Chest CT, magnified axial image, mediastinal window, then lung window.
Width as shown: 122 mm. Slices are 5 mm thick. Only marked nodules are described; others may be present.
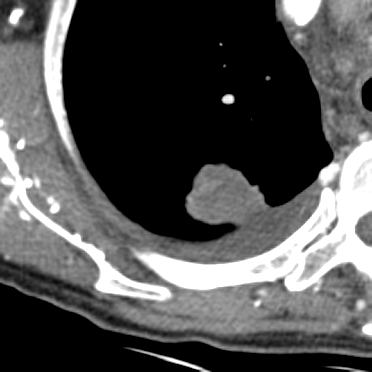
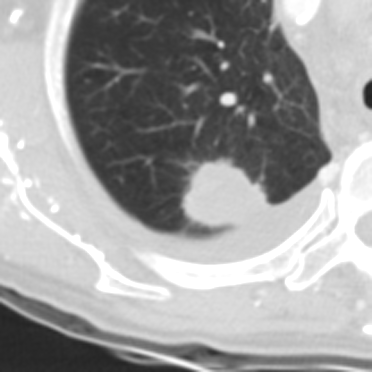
Findings: This slice shows a solid mass of about 31 x 23 mm in the lung. It is of uniform soft-tissue density and hides the vessels within it.
Impression: 31 mm solid mass in the lung.